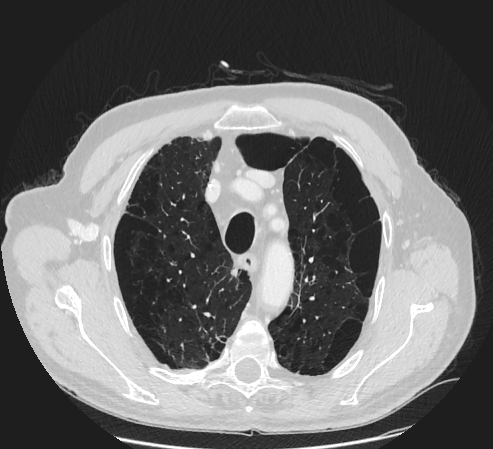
CT of the lungs, contrast-enhanced, series of six axial images, cranial to caudal, lung window settings.
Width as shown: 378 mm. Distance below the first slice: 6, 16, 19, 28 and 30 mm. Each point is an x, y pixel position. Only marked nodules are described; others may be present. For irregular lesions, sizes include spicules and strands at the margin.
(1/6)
This slice shows a solid nodule of about 7 mm in the lung. This slice passes near its upper edge. Position: (234, 273).
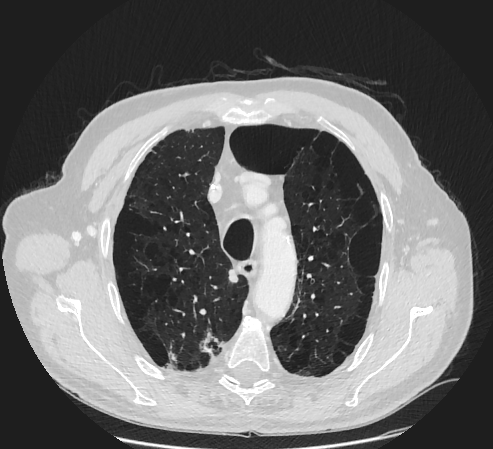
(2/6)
At least three nodules are seen on this slice. (1) Solid nodule, 7 mm, in the upper zone of the right lung, posteriorly, at (172, 356). (2) Cluster of touching nodules or irregular nodule, 18 x 15 mm, in the right upper zone, posterior, at (204, 346). (3) Solid nodule, 12 x 8 mm, at (233, 278).
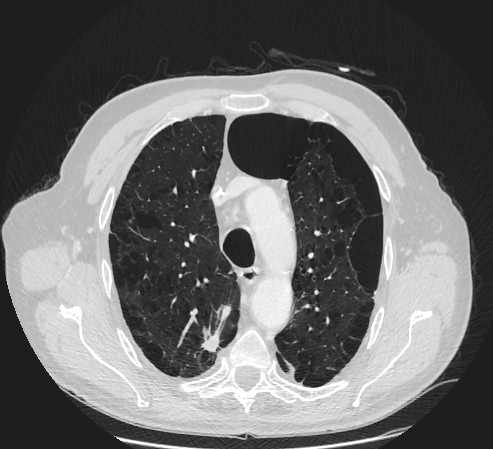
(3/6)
This slice shows an irregular nodule or cluster of touching nodules of about 21 x 18 mm in the right upper zone, posterior. It is dense throughout, with no ground-glass part. Position: (211, 345).
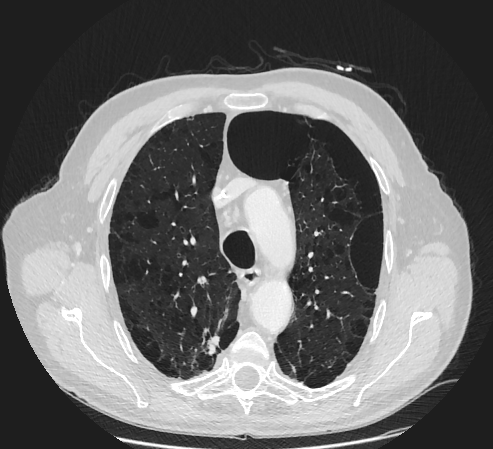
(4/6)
There is a solid nodule in the right upper lung, posteriorly, measuring about 17 x 11 mm. Position: (212, 344).
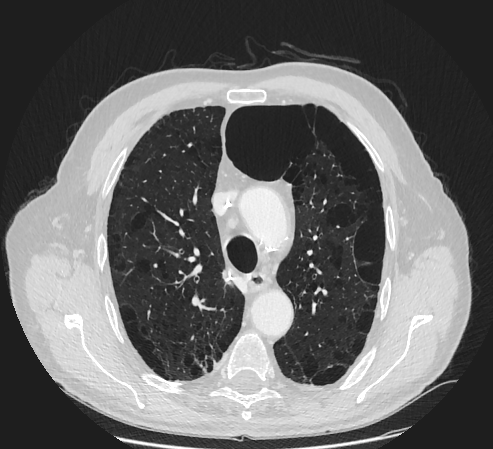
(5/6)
Nodule in the upper zone of the right lung, against the mediastinum or hilum, about 12 x 5 mm. Position: (224, 275).
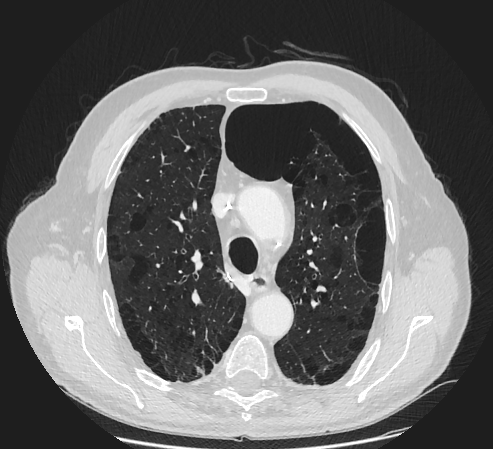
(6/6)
There are two pulmonary nodules on this slice. (1) 8 x 4 mm nodule in the right upper lung, at (225, 278). (2) Nodule, 4 mm, in the right upper zone, at (232, 285).
Impression: These slices show multiple nodules.